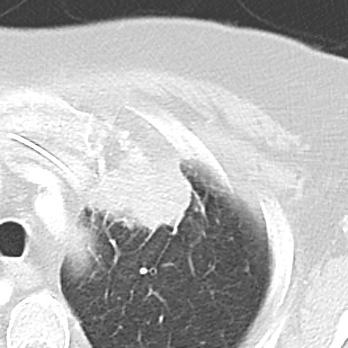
CT of the lungs, six magnified axial slices from top to bottom, lung window settings.
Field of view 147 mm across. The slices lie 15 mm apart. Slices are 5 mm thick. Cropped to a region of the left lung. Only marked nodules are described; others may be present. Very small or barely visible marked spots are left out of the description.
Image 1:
Solid mass in the left lung, about 4.5 x 3.4 cm.
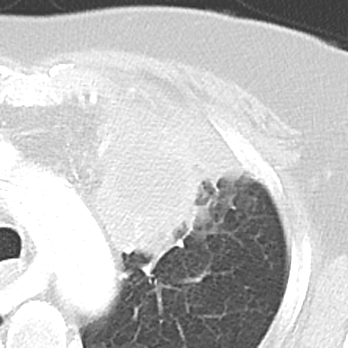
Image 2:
A solid mass is seen in the left lung; it measures about 6.5 x 6.3 cm on this slice.
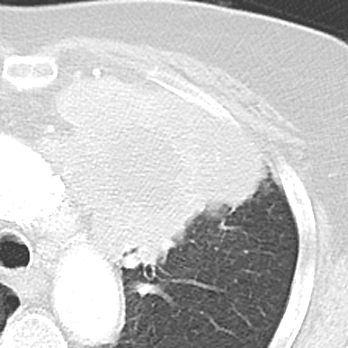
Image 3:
Solid mass in the left lung, about 9.4 x 7.3 cm.
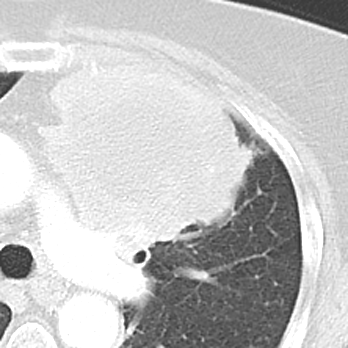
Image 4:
Solid mass in the left lung, about 9.3 x 8.0 cm.
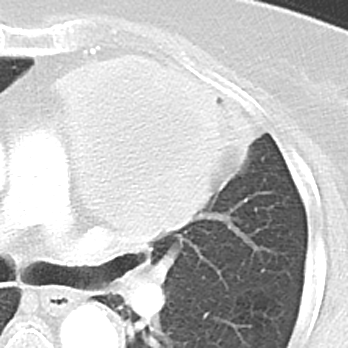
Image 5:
This slice shows a solid mass of about 9.0 x 7.4 cm in the left lung.
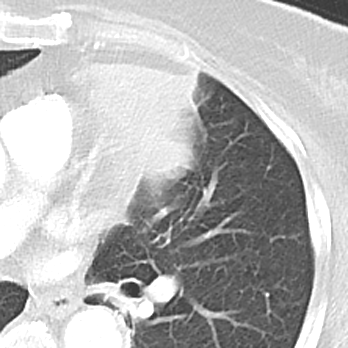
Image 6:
Solid mass in the left lung, about 6.0 x 4.6 cm.
Summary: Solid mass in the left lung, up to 9.4 cm on these images.